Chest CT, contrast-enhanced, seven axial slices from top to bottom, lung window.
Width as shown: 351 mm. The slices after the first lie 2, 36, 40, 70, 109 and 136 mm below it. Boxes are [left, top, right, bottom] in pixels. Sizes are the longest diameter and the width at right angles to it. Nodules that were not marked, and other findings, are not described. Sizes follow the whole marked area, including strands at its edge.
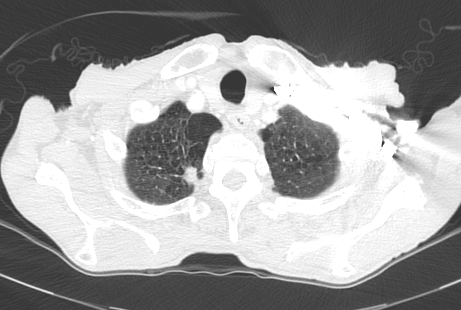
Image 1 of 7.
Solid nodule in the right upper lobe, posteriorly, about 14 x 11 mm. Position: [184, 167, 198, 185].
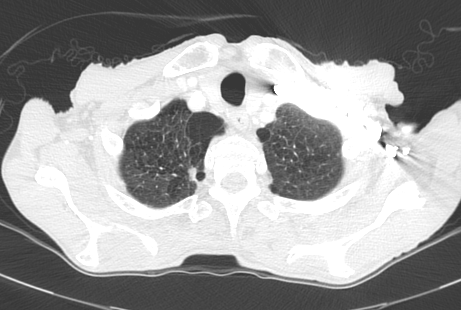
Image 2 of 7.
There is a solid nodule in the right upper lobe, posteriorly, measuring about 13 x 10 mm. It lies within [187, 167, 198, 183].
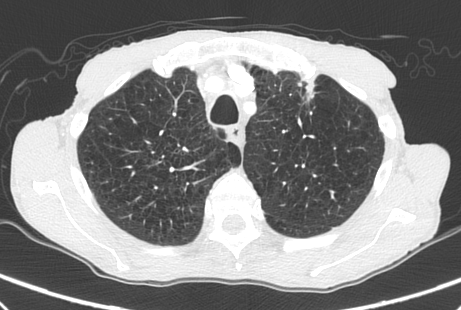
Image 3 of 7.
Solid nodule in the left upper lobe, anteriorly, about 24 x 11 mm. Location on the image: [305, 74, 317, 103].
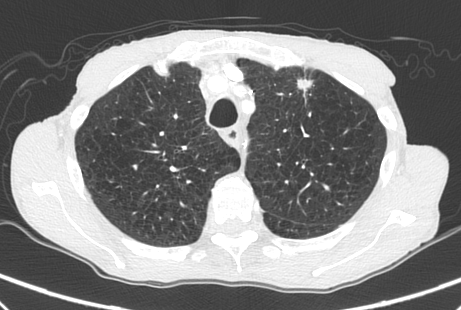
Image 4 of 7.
Solid nodule in the left upper lobe, anterior, about 16 x 13 mm. It lies within [297, 78, 315, 97].
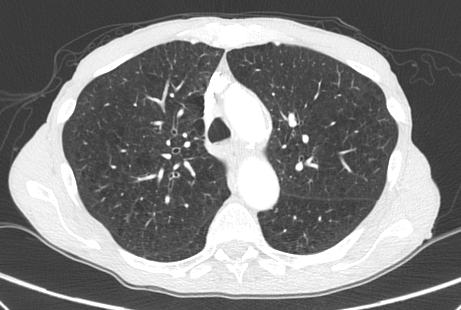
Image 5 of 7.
No nodule is marked on this slice.
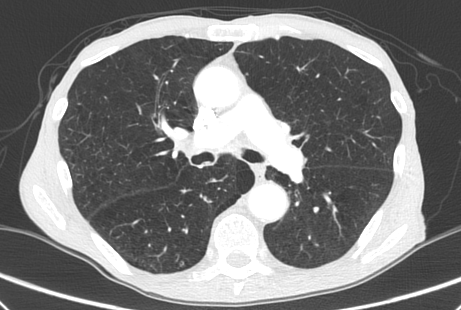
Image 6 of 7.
No nodule is recorded at this level.
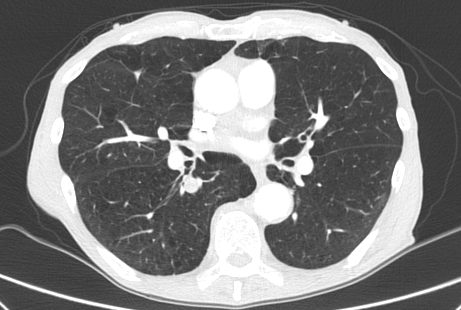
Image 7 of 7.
A solid nodule is seen in the right lung; it measures about 13 x 10 mm on this slice. It is larger on the slices below. Location on the image: [184, 176, 198, 192].
Impression: Three nodules are seen on these slices in both lungs.